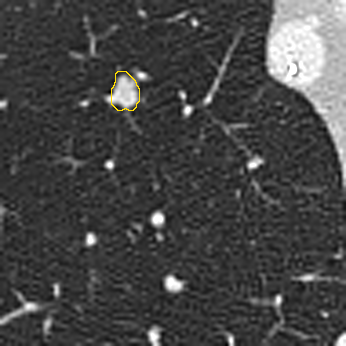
Thoracic CT, targeted axial image, lung window settings.
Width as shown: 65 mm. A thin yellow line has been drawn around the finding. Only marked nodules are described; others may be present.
A solid nodule is seen in the lung, away from the chest wall; it measures about 7 x 5 mm on this slice. It is of uniform soft-tissue density and hides the vessels within it.